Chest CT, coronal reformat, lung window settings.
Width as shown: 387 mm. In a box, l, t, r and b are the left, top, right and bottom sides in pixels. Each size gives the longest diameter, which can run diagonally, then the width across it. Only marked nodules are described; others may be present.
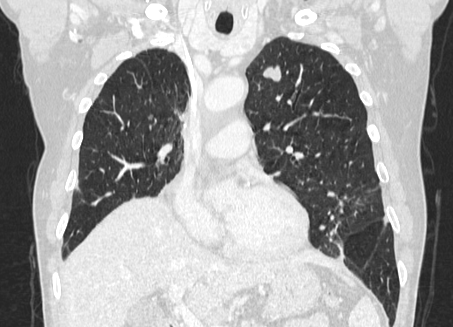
This plane shows a solid pulmonary nodule of about 16 by 14 mm in the upper zone of the left lung. Its bounding box is l=264, t=65, r=281, b=81.